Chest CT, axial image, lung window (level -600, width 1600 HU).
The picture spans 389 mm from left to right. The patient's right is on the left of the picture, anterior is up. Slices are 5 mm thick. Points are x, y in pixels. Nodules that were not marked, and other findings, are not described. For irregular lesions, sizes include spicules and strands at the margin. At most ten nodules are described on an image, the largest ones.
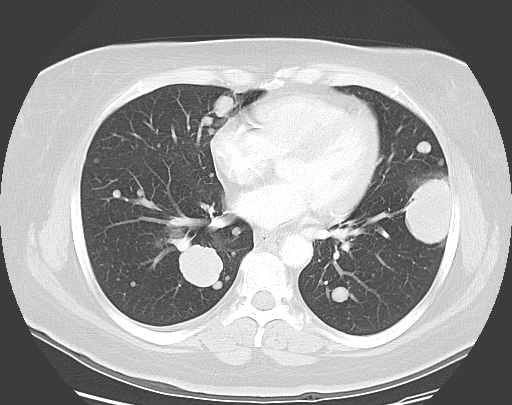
Description: Numerous pulmonary lesions are seen on this slice. (1) 0.4 x 0.4 cm nodule in the right lung, at (96, 161). (2) 0.6 x 0.6 cm nodule in the right lung, away from the chest wall, at (117, 194). (3) 0.6 x 0.5 cm nodule in the right lung, surrounded by aerated lung, at (140, 193). (4) 5.4 x 3.0 cm solid lung mass in the right lung, at (202, 267). (5) Cluster of touching nodules or irregular nodule, 1.8 x 1.5 cm, in the right lung, anteriorly, at (224, 106). (6) 0.8 x 0.6 cm nodule in the mid zone of the right lung, at (236, 232). (7) Nodule, 1.5 x 1.1 cm, in the left lung, posteriorly, away from the chest wall, at (337, 295). (8) 1.2 x 1.0 cm nodule in the left mid zone, anteriorly, close to the pleura, at (423, 147). (9) 5.2 x 3.7 cm solid lung mass in the left lung, against the costal pleura, at (429, 215). (10) Nodule, 0.8 x 0.4 cm, in the left lung, in contact with the chest wall pleura, at (441, 162).
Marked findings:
Multiple pulmonary lesions in both lungs, up to 5.4 cm here.